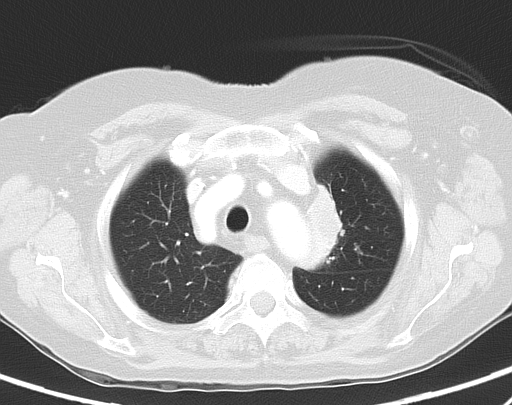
Thoracic CT with intravenous contrast, series of five axial images, cranial to caudal, lung window settings.
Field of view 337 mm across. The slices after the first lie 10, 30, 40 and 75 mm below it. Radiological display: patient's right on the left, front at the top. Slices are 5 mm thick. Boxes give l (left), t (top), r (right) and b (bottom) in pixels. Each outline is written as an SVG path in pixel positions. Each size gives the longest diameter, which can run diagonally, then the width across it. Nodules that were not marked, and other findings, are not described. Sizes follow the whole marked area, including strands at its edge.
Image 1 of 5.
This slice shows an irregularly shaped solid mass of about 55 x 22 mm in the left upper lobe, against the mediastinum or hilum. It lies within l=303, t=187, r=342, b=269.
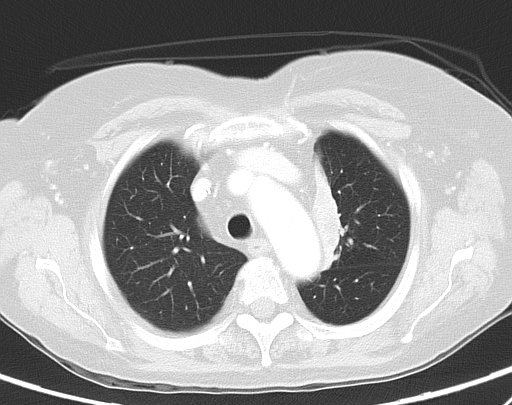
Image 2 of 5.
About 71 x 18 mm here. It is dense throughout, with no ground-glass part. Position: l=312, t=161, r=339, b=268.
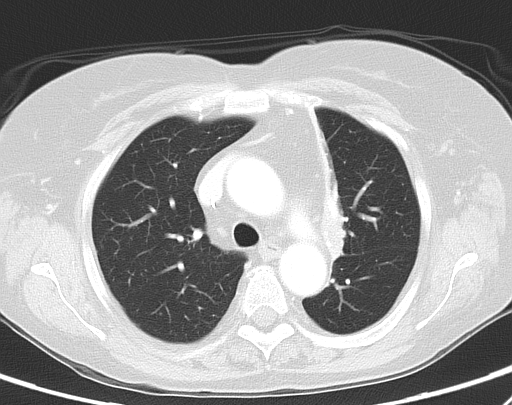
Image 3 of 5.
At this level it is about 100 x 17 mm. Outline: M311 108L313 130L319 144L326 177L322 235L330 255L337 257L344 246V217L339 206L337 190L332 180L331 168L322 142L319 124L313 108Z.
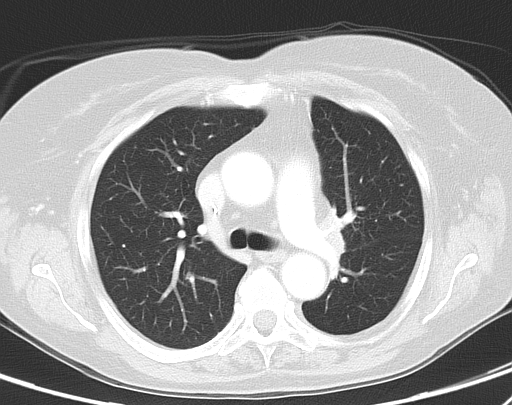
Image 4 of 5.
The mass measures about 31 x 14 mm here. Location on the image: l=320, t=210, r=344, b=256.
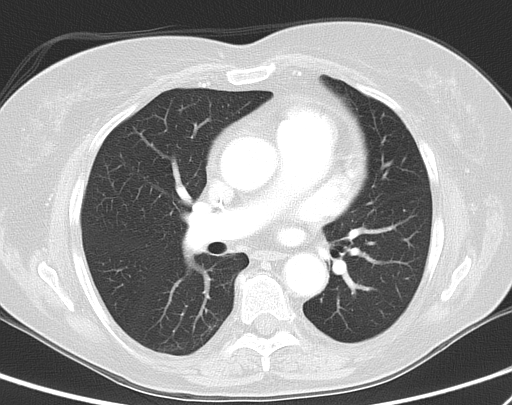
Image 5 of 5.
No nodule is marked on this slice.
Impression: Solid mass in the left upper lobe, up to 100 mm on these images.